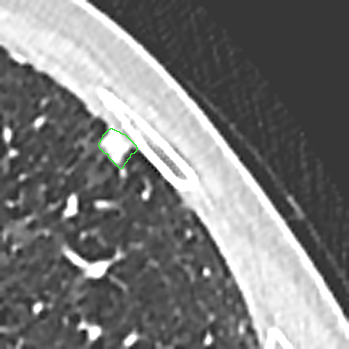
CT of the lungs, magnified transverse slice, lung window (level -600, width 1500 HU).
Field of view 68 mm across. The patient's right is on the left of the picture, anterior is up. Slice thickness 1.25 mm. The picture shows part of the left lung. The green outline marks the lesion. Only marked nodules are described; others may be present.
Solid lung nodule in the left lung, about 7 mm.